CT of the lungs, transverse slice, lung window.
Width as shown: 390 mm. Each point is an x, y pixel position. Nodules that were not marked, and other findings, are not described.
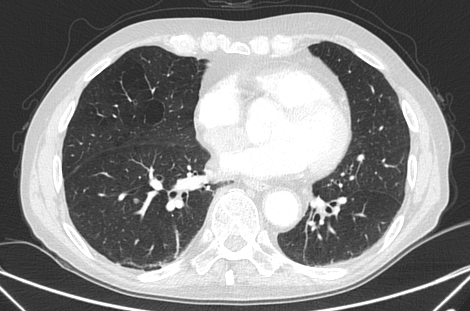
Nodule in the right lower zone, away from the chest wall, about 0.5 x 0.4 cm. It lies at (136, 200).